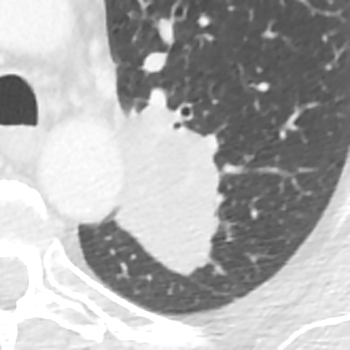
CT of the lungs, targeted transverse slice, lung window (level -600, width 1600 HU).
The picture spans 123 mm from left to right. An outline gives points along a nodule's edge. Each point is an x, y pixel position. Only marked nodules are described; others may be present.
FINDINGS: There is a solid mass in the lung, abutting the mediastinal or hilar structures, measuring about 61 by 40 mm. It is dense throughout, with no ground-glass part. Its outline runs through 145,106 130,115 119,132 125,183 117,219 144,249 174,270 192,273 205,263 215,228 215,145 186,127 174,129 172,125 177,122 177,115.
Conclusion: Solid mass in the lung, 61 mm. A lung mass over 3 cm is treated as cancer until proven otherwise and usually needs PET/CT and tissue sampling.